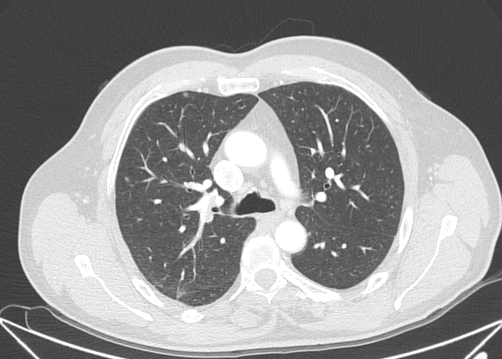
Thoracic CT, contrast-enhanced, axial slice, lung window (level -600, width 1600 HU).
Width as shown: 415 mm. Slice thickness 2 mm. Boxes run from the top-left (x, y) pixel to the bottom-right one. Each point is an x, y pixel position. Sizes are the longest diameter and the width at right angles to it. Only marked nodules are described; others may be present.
This slice shows two pulmonary nodules. (1) Lung nodule, 0.6 x 0.4 cm, in the right lung, anterior, surrounded by aerated lung, within (179, 144) to (185, 150). (2) Lung nodule, 0.4 x 0.4 cm, in the right lung, anteriorly, at (186, 95).